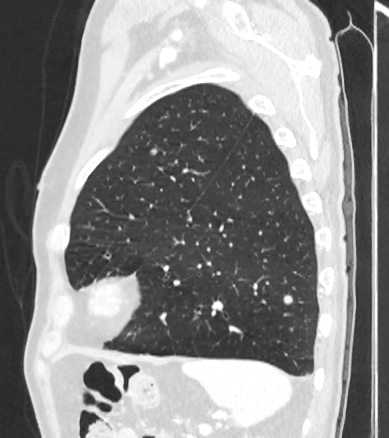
Chest CT, contrast-enhanced, sagittal reconstruction, lung window settings.
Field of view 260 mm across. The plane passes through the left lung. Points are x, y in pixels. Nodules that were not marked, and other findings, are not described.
- Findings: Two nodules are seen on this plane. (1) Pulmonary nodule, 4 mm, in the left upper zone, at (154, 152). (2) Solid pulmonary nodule, 6 mm, in the left lower zone, posterior, at (288, 299).
- Impression: Two pulmonary nodules, the largest 6 mm on this plane.